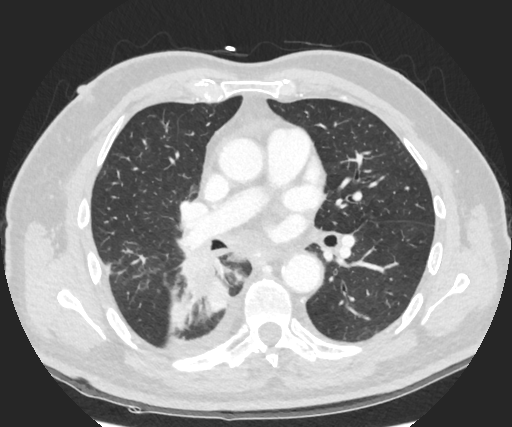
CT of the chest, contrast-enhanced, series of five axial images, cranial to caudal, lung window settings.
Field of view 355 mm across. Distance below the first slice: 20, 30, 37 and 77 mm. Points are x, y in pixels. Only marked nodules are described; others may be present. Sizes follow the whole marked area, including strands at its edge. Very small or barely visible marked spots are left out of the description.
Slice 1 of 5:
There is an irregular mass or group of merging nodules in the right mid lung, posteriorly, measuring about 7.9 x 5.3 cm. Position: (205, 274).
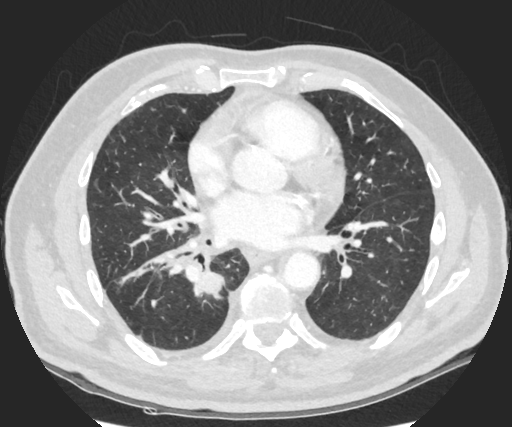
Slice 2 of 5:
Solid lung nodule in the mid zone of the right lung, posterior, about 2.4 x 2.2 cm. Position: (210, 283).
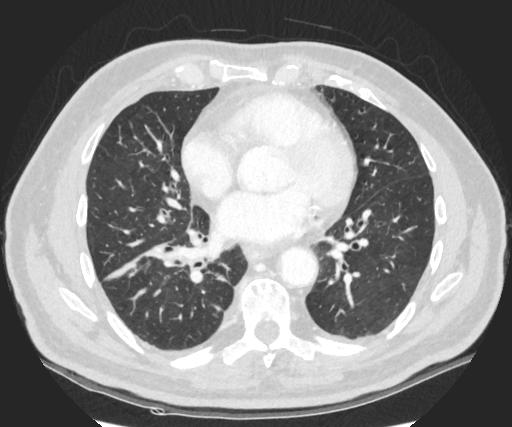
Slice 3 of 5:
An elongated opacity is seen in the lower zone of the right lung; it measures about 2.4 x 0.4 cm on this slice. Location on the image: (132, 264).
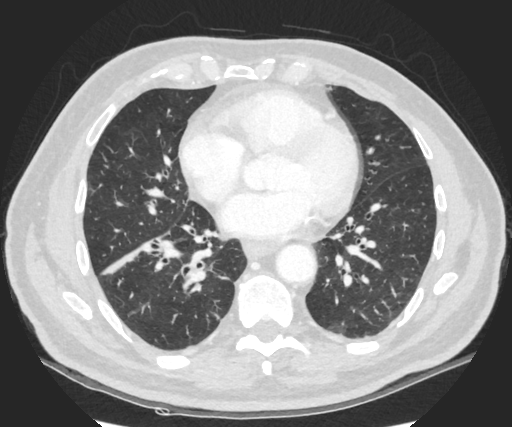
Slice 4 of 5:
This slice shows a band-like opacity of about 3.4 x 0.7 cm in the right lower zone. Position: (122, 261).
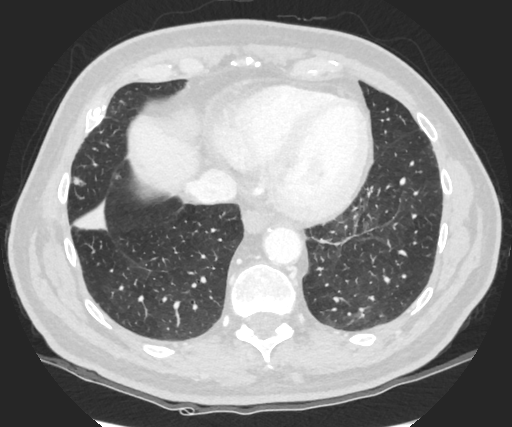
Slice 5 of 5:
There are two pulmonary nodules on this slice. (1) Solid lung nodule, 0.6 x 0.5 cm, in the right basal zone, at (77, 182). (2) 2.7 x 1.9 cm solid lesion in the right lower zone, at (95, 221).
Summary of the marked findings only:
These slices show multiple lesions in the right lung.